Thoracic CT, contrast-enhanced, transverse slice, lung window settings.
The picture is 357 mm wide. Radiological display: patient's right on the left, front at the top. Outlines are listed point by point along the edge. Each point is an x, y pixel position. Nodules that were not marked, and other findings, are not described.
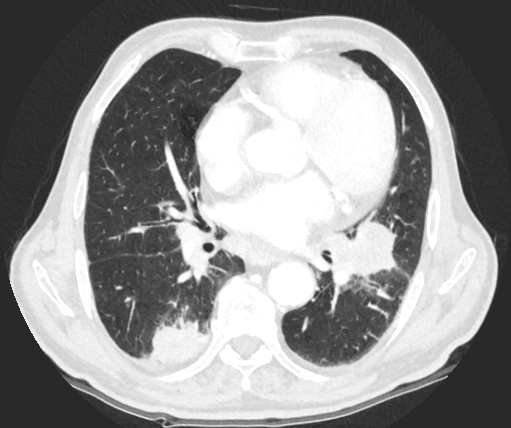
On this image: This slice shows two pulmonary lesions. (1) Solid mass, 42 by 27 mm, in the right mid zone, posteriorly, outline 208,336 197,333 191,327 181,330 163,329 156,334 154,339 155,351 153,358 159,360 161,363 174,363 189,359 203,347. (2) Solid mass, 51 by 40 mm, in the left mid lung, abutting the mediastinal or hilar structures, outline 393,236 381,226 368,222 362,224 355,241 348,241 340,233 326,240 333,255 332,268 346,269 350,274 391,268.
IMPRESSION: Multiple pulmonary lesions in both lungs, up to 51 mm here.